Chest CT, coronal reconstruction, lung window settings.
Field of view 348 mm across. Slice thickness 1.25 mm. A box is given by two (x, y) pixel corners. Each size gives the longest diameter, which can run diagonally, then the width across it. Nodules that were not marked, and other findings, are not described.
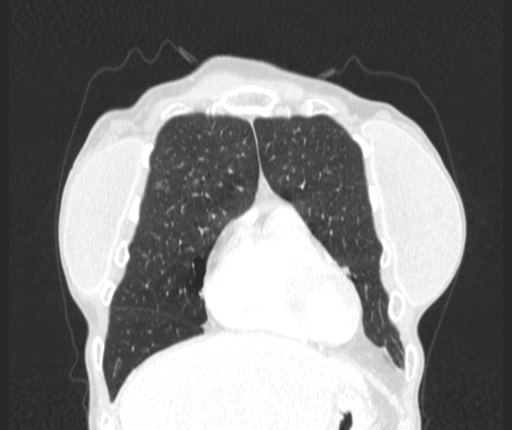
Description: A lung nodule is seen in the left lung; it measures about 8 x 5 mm on this plane. Its bounding box is (342, 266)-(351, 275).
Impression: Left lung: lung nodule, mean diameter 6 mm.